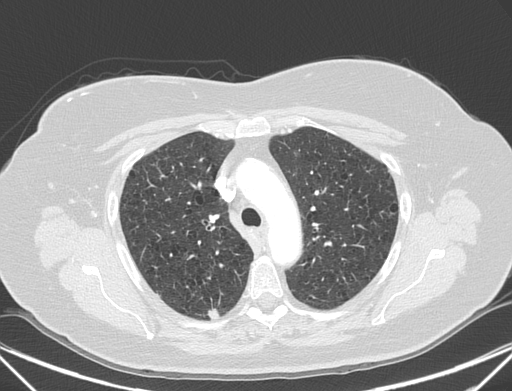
CT of the lungs, whole-chest slice followed by magnified views.
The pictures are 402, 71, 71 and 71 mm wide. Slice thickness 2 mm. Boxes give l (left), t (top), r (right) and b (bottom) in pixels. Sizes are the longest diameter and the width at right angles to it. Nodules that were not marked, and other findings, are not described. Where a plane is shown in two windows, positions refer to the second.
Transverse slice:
There is a solid pulmonary nodule in the right upper zone, posteriorly, abutting the pleura, measuring about 10 by 10 mm. Location on the image: l=208, t=308, r=220, b=320.
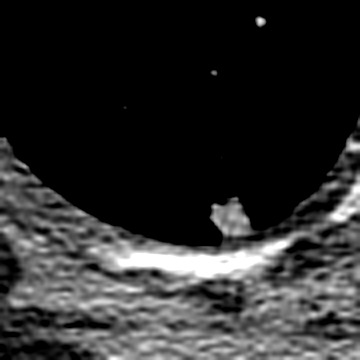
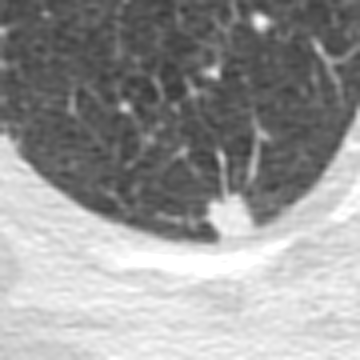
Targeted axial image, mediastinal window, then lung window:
A solid pulmonary nodule is seen in the upper zone of the right lung, abutting the pleura; it measures about 10 by 10 mm on this slice. It lies within l=208, t=192, r=257, b=243.
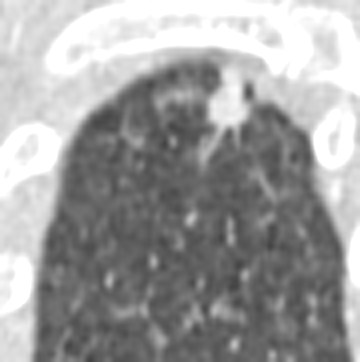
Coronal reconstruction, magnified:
A solid pulmonary nodule is seen in the right upper zone; it measures about 13 by 10 mm on this plane. Location on the image: l=208, t=66, r=254, b=132.
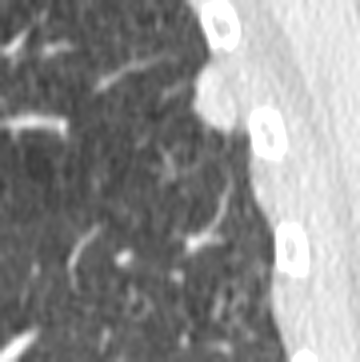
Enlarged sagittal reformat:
Solid pulmonary nodule in the upper zone of the right lung, about 14 by 8 mm. It lies within l=195, t=66, r=243, b=132.
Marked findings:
Solid pulmonary nodule in the upper zone of the right lung. It is 10 by 10 mm at its widest and spans 13 mm craniocaudally.